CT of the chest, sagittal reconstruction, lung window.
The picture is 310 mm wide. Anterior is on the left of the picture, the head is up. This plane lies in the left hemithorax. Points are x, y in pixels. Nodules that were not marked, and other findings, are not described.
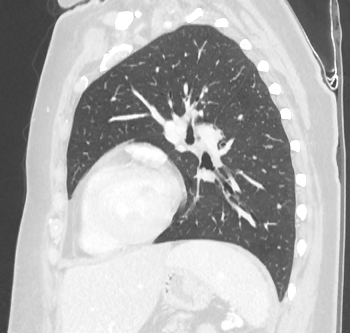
FINDINGS: This plane shows two pulmonary nodules. (1) 6 by 4 mm solid lesion in the left upper lung, at (202, 101). (2) 5 mm lung nodule in the left lower lung, posteriorly, at (278, 206).
IMPRESSION: Two pulmonary nodules, the largest 6 mm on this plane.